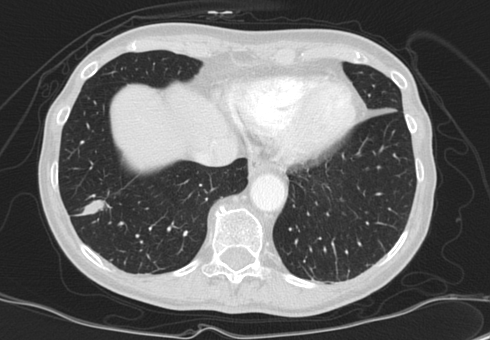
CT of the chest with intravenous contrast, axial slice, lung window.
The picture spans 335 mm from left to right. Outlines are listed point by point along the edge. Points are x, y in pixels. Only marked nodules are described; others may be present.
Solid nodule in the right lower lobe, about 20 x 7 mm. Its outline runs through 103,202 93,202 85,207 81,215 78,215 96,212 103,207.